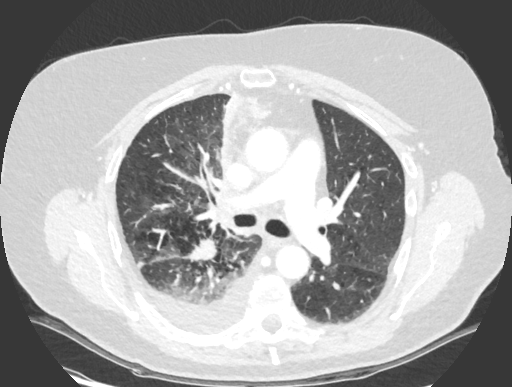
Chest CT with intravenous contrast, axial image, lung window (level -600, width 1500 HU).
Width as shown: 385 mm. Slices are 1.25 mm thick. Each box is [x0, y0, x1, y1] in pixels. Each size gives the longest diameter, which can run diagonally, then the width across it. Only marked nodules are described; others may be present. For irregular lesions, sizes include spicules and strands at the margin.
This slice shows a solid lesion of about 25 by 17 mm in the right lung, posterior. Position: [184, 239, 216, 261].